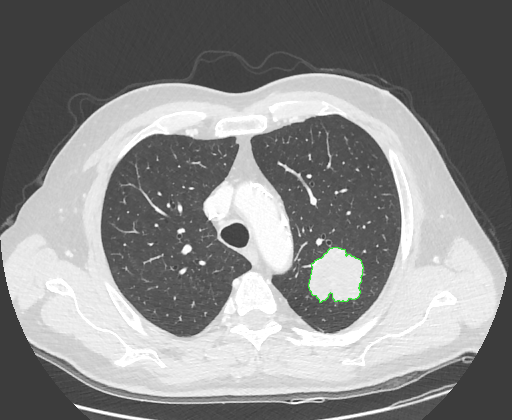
Thoracic CT, contrast-enhanced, axial image through the upper lungs, lung window (level -600, width 1600 HU).
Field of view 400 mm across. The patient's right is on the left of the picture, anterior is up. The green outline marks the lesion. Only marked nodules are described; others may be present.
{"findings": "This slice shows a solid mass of about 4.6 x 4.3 cm in the left upper lung, posteriorly, peripheral.", "appearance": "It is of uniform soft-tissue density and hides the vessels within it.", "impression": "4.6 cm solid mass in the left upper lung."}